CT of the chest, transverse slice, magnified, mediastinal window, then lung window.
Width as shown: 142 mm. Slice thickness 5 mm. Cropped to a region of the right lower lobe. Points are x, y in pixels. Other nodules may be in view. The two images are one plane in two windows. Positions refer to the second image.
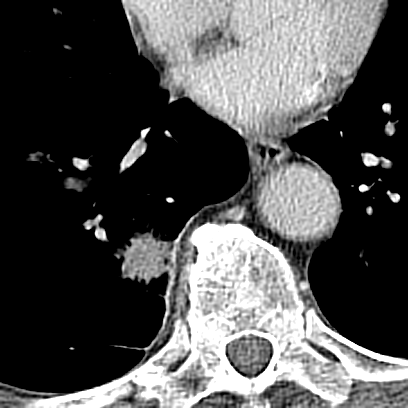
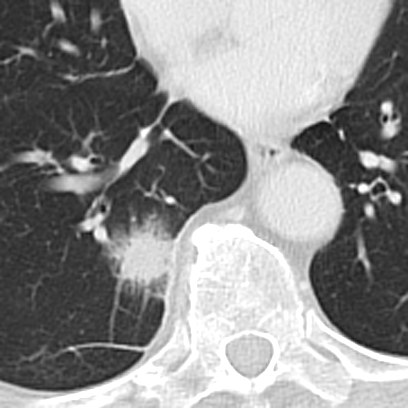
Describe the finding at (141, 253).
Mass in the right lower lobe, about 31 x 25 mm.